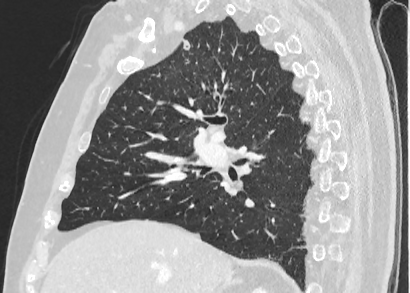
CT of the lungs with intravenous contrast, sagittal reconstruction, lung window (level -500, width 1500 HU).
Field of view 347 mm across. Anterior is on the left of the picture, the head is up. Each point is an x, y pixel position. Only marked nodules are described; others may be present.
On this image: There is a solid nodule in the upper lobe, anteriorly, measuring about 0.8 x 0.5 cm. It is of uniform soft-tissue density and hides the vessels within it. It lies at (186, 44).
Conclusion: Upper lobe: solid nodule, mean diameter 0.6 cm.